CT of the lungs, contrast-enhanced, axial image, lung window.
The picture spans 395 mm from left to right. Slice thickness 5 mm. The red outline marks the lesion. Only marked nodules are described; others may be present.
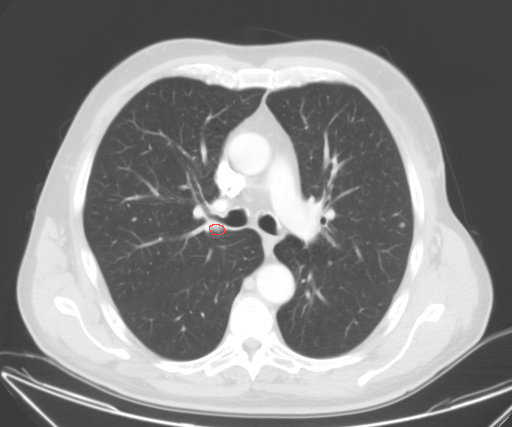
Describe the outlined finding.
Solid lesion in the mid zone of the right lung, about 1.1 x 0.7 cm.